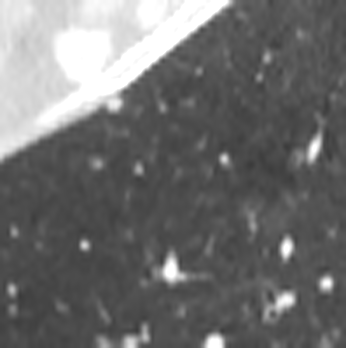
CT of the chest, enlarged sagittal reformat, lung window settings.
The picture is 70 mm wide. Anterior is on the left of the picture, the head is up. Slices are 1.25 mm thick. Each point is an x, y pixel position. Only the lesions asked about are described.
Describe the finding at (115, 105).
Nodule, about 3 mm.